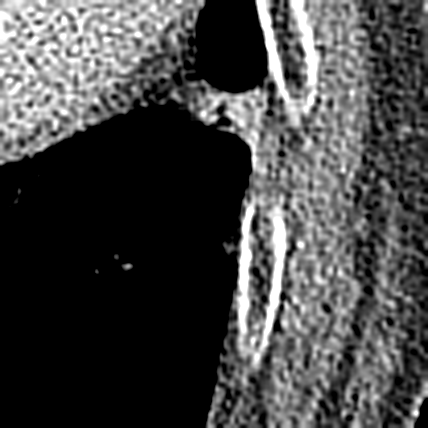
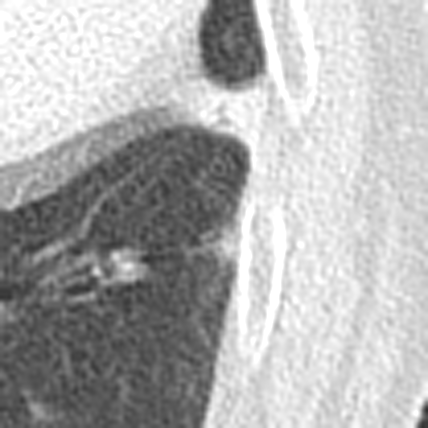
CT of the chest, targeted axial image, shown in a soft-tissue window and a lung window.
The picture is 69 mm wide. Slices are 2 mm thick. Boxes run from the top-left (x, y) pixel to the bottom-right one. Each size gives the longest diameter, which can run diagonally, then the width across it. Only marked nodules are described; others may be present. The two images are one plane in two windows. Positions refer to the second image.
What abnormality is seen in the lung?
A nodule is seen in the lung, abutting the pleura; it measures about 0.6 x 0.4 cm on this slice.
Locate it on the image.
Its bounding box is (218, 227) to (238, 262).